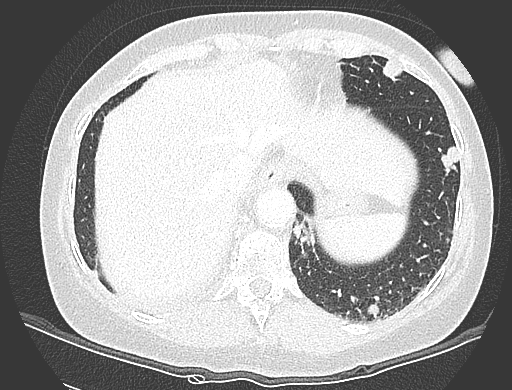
CT of the chest, axial slice, lung window (level -600, width 1500 HU).
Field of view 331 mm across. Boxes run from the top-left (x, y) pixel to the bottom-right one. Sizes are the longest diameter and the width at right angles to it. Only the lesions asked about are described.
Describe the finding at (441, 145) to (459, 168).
Lung nodule in the left lower zone, against the costal pleura, about 16 by 11 mm.
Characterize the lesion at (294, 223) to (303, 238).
Lung nodule in the left lower zone, about 11 by 6 mm.
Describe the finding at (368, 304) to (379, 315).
Rounded lung nodule in the lower zone of the left lung, posterior, against the costal pleura, about 9 mm.